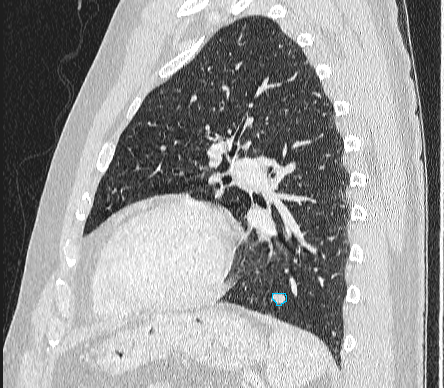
CT of the lungs, sagittal reformatted image, lung window (level -450, width 1500 HU).
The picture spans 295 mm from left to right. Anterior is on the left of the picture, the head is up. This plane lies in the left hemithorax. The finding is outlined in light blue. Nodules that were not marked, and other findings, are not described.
{"findings": "There is a solid lung nodule in the left lower lobe, measuring about 0.9 x 0.8 cm.", "impression": "Solid lung nodule in the left lower lobe, 0.9 cm in average diameter."}